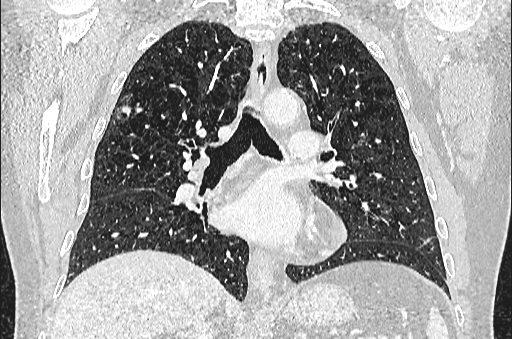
CT of the chest with intravenous contrast, coronal reconstruction, lung window settings.
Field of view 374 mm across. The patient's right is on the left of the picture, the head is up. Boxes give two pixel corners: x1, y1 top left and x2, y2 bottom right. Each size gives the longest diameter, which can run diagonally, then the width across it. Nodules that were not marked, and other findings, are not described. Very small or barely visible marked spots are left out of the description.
Solid nodule in the right upper lobe, about 7 mm. Position: x1=122 y1=106 x2=131 y2=112.